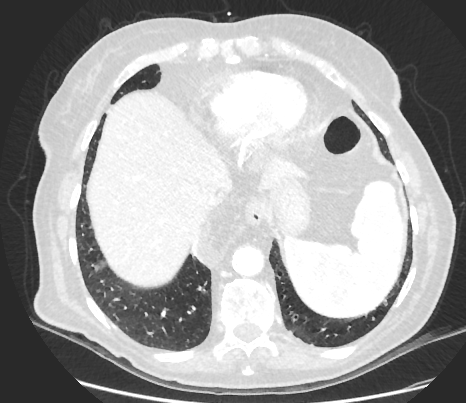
Thoracic CT, contrast-enhanced, axial image, lung window.
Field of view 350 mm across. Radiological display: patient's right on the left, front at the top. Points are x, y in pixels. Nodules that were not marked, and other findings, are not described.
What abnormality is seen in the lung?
Solid nodule in the right lower lobe, about 5 mm. It is larger on the slices below.
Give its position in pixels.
It lies at (97, 268).